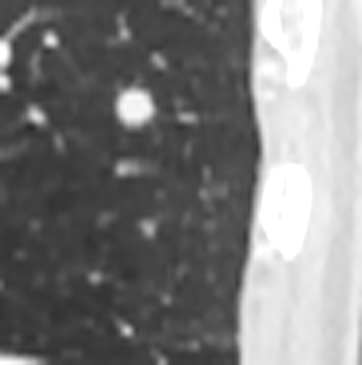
Thoracic CT, targeted sagittal reconstruction, lung window.
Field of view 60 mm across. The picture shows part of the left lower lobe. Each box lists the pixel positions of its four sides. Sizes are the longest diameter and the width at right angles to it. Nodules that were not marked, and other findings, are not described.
FINDINGS: A solid pulmonary nodule is seen in the left lower lobe; it measures about 0.6 x 0.5 cm on this plane. It is dense throughout, with no ground-glass part. It lies within left=123, top=91, right=153, bottom=128.
IMPRESSION: Left lower lobe: solid pulmonary nodule, 0.6 cm.